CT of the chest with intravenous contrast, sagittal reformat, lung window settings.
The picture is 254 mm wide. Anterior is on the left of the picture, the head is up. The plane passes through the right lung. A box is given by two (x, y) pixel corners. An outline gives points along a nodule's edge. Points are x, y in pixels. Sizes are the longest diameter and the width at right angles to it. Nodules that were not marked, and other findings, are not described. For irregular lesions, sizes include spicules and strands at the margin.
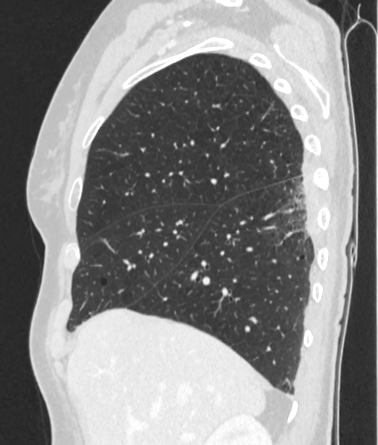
On this image: Two lesions are seen on this plane. (1) Solid nodule, 5 by 3 mm, in the right lung, posteriorly, within (285, 232)-(292, 236). (2) 49 by 15 mm elongated, band-like lesion in the right mid lung, posterior, outline (302, 165) (302, 174) (297, 177) (303, 182) (296, 188) (302, 194) (302, 204) (297, 207) (303, 209) (308, 237) (315, 230) (313, 198) (317, 190) (309, 180) (307, 165).
Summary: Two pulmonary lesions, the largest 49 mm on this plane.